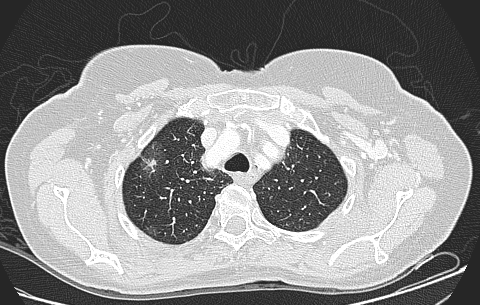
Thoracic CT, transverse slice, lung window (level -500, width 1500 HU).
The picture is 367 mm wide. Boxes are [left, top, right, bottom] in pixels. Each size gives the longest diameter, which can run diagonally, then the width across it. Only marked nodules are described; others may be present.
- Findings: This slice shows a solid nodule of about 6 by 4 mm in the right upper lung, close to the pleura.
- Appearance: It is of uniform soft-tissue density and hides the vessels within it.
- Position: [148, 160, 155, 166].
- Impression: Solid nodule in the right upper lung, mean diameter 5 mm.